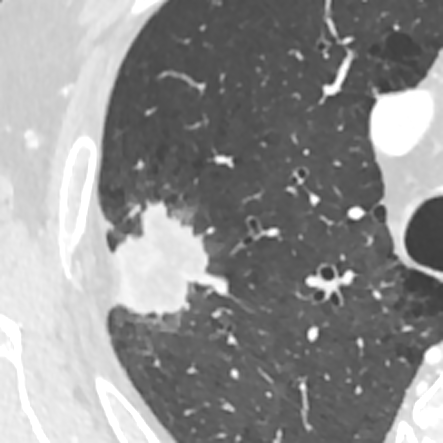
CT of the chest, enlarged axial slice, lung window (level -600, width 1600 HU).
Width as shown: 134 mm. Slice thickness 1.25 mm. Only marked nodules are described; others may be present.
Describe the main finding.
A solid mass is seen in the lung; it measures about 37 x 31 mm on this slice.